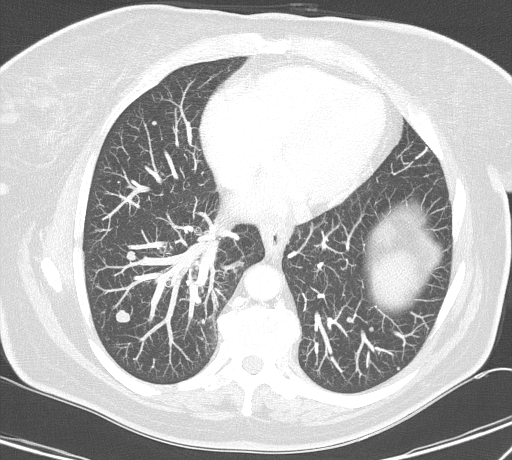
CT of the lungs, 11 mm axial MIP, lung window.
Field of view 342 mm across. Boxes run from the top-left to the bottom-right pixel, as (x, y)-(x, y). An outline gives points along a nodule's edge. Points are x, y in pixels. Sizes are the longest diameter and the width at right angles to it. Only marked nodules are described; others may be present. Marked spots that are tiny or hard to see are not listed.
At least six nodules are seen on this projection. (1) Solid nodule, 11 x 11 mm, in the right lower lobe, posterior, outline (122, 309) (117, 312) (116, 321) (118, 323) (125, 324) (131, 320) (131, 314). (2) Nodule, 7 mm, in the right lower zone, within (127, 251)-(136, 261). (3) 5 mm nodule in the right lower zone, anterior, within (151, 121)-(158, 127). (4) 5 mm nodule in the right lower zone, posteriorly, within (200, 318)-(206, 325). (5) Nodule, 6 x 4 mm, in the left lower lung, posteriorly, within (345, 317)-(354, 323). (6) Nodule, 4 mm, in the lower zone of the left lung, posterior, at (371, 330).